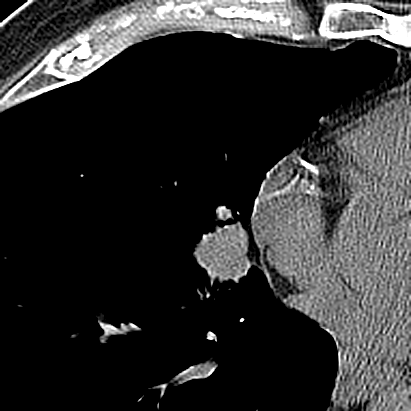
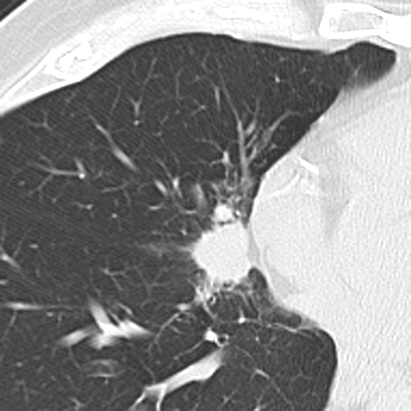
CT of the lungs, axial slice, magnified, mediastinal window, then lung window.
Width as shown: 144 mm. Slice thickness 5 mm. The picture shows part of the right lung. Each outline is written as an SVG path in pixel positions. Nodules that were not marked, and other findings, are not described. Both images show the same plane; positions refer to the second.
A solid mass is seen in the right lung; it measures about 34 x 22 mm on this slice. On the soft-tissue window it remains visible, about 40 HU. Outline: M223 207L215 210L213 222L200 233L194 243V259L202 274L196 287V300H203L219 287L239 283L250 272L251 255L244 228L240 220Z.